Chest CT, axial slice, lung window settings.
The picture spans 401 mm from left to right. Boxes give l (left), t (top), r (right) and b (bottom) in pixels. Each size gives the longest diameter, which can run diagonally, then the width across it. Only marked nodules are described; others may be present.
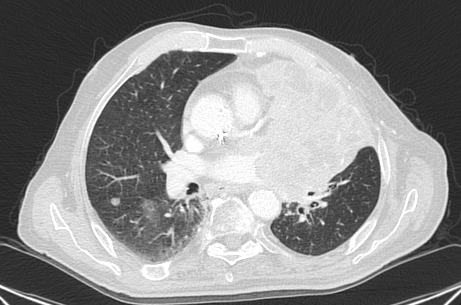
FINDINGS: This slice shows a solid pulmonary nodule of about 8 x 6 mm in the right lung, posterior. It is of uniform soft-tissue density and hides the vessels within it. Location on the image: l=112, t=198, r=120, b=205.